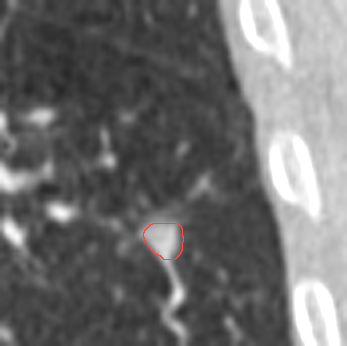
Chest CT, coronal reformat, magnified, lung window settings.
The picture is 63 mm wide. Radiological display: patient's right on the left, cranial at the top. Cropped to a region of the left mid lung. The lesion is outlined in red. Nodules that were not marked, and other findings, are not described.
On this image: This plane shows a solid nodule of about 7 mm in the left mid zone.